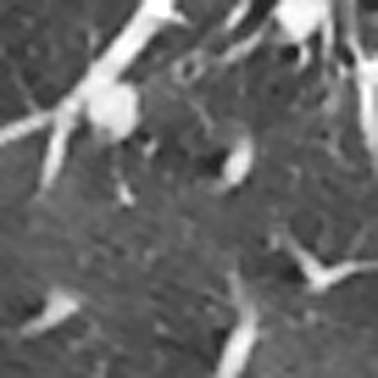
CT of the chest, targeted transverse slice, lung window (level -550, width 1400 HU).
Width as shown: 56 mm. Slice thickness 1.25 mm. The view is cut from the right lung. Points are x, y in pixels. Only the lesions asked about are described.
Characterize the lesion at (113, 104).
Solid nodule in the right lung, about 6 mm.